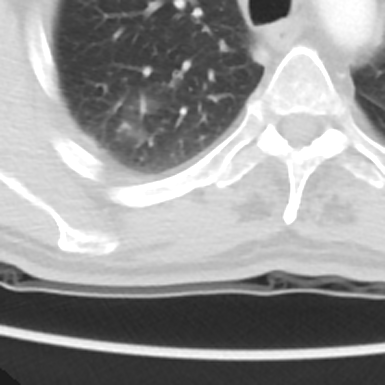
Thoracic CT, five magnified axial slices from top to bottom, lung window.
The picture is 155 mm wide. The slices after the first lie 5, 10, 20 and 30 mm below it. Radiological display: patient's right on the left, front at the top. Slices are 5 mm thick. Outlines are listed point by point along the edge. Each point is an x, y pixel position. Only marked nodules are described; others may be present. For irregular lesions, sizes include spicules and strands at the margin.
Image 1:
Solid mass in the lung, about 2.2 x 1.4 cm. Outline: 154,98 145,98 134,105 139,114 139,124 135,128 125,124 119,131 138,149 149,139 149,130 140,121 140,115 160,116 162,103.
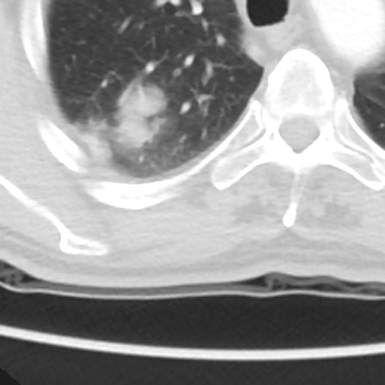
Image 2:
At this level it is about 4.0 x 2.7 cm. Outline: 160,89 150,85 128,89 113,111 113,124 108,118 91,117 74,125 99,162 117,154 134,156 146,144 153,144 169,108.
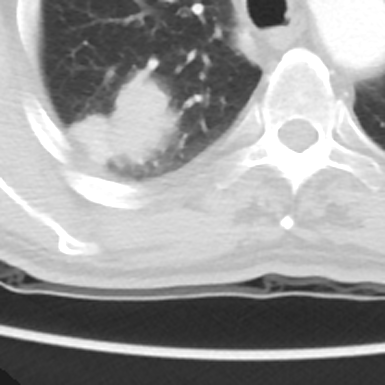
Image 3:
About 4.7 x 3.9 cm here. Outline: 155,69 131,71 121,83 115,102 108,111 93,111 69,124 82,145 105,165 132,166 150,162 164,154 178,136 184,114 173,98 171,84.
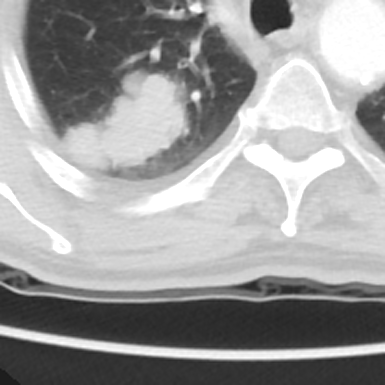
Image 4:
About 5.6 x 3.6 cm here. It is dense throughout, with no ground-glass part. Outline: 184,76 177,69 127,73 103,118 65,130 63,145 80,162 106,171 152,162 190,133 190,94.
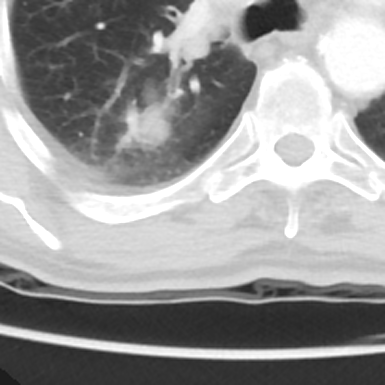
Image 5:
About 3.4 x 2.3 cm here. Its edge follows 156,80 145,85 141,93 141,108 133,96 126,102 122,112 124,130 115,134 116,153 149,153 163,146 171,136 182,108 174,98 164,97.
Summary: Solid mass in the lung, up to 5.6 cm on these images.